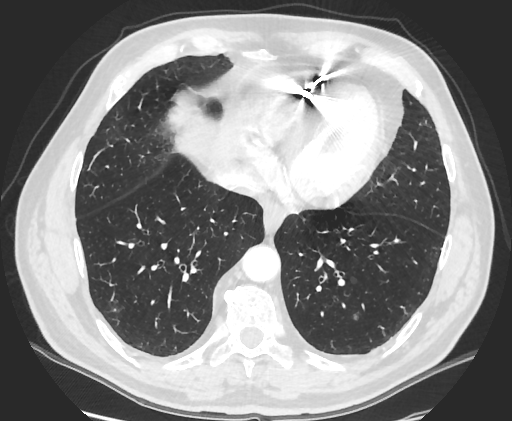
Chest CT with intravenous contrast, transverse slice through the lower lungs, lung window (level -550, width 1400 HU).
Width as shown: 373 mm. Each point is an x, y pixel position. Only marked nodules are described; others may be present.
A nodule is seen in the left lower lung, posterior; it measures about 5 mm on this slice. Position: (356, 317).